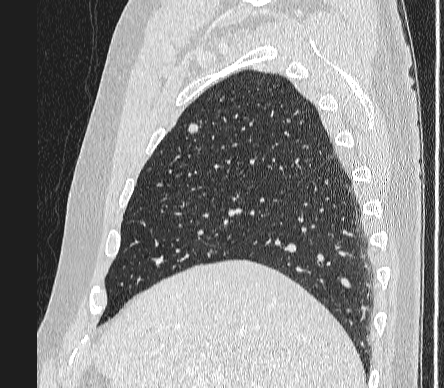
CT of the chest, contrast-enhanced, sagittal reformat, lung window.
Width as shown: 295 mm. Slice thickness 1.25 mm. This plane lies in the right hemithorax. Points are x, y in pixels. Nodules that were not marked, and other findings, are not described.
A solid lung nodule is seen in the right upper lung, anteriorly; it measures about 0.9 x 0.7 cm on this plane. Position: (194, 127).